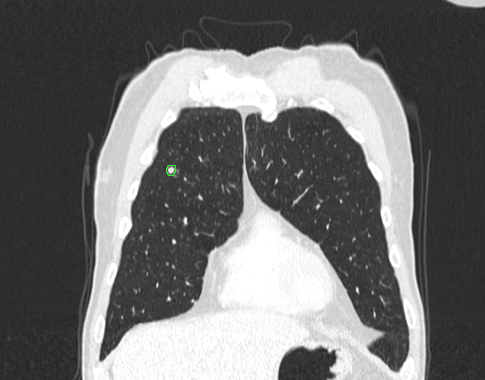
Thoracic CT with intravenous contrast, coronal reformat, lung window settings.
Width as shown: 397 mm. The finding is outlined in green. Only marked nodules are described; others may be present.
Description: There is a lung nodule in the right mid lung, measuring about 8 by 6 mm.
Impression: Right mid lung: lung nodule, 7 mm in average diameter.